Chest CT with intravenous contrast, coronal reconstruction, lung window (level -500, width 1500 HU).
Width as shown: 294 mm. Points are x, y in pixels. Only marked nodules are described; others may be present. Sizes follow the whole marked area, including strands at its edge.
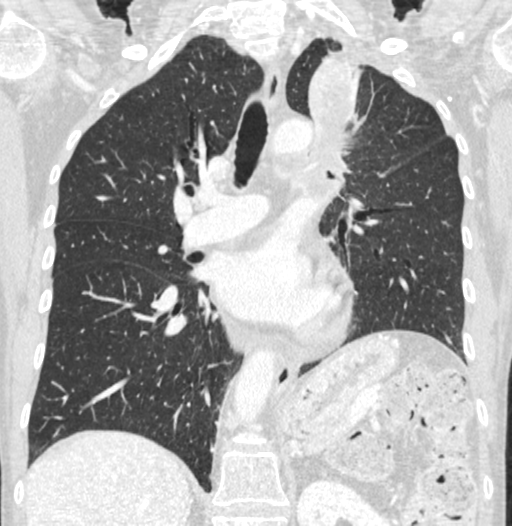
Findings: This plane shows an irregularly shaped solid lung mass of about 8.2 x 4.0 cm in the left upper lobe. It is of uniform soft-tissue density and hides the vessels within it. It lies at (332, 94).
Impression: Left upper lobe: solid lung mass, 8.2 cm.